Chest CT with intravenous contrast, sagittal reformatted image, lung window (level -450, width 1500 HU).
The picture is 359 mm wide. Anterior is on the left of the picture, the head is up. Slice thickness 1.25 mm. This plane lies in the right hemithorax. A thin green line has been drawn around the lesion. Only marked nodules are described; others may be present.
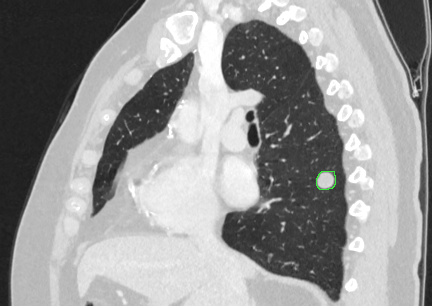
This plane shows a solid nodule of about 18 by 15 mm in the right lung, posteriorly.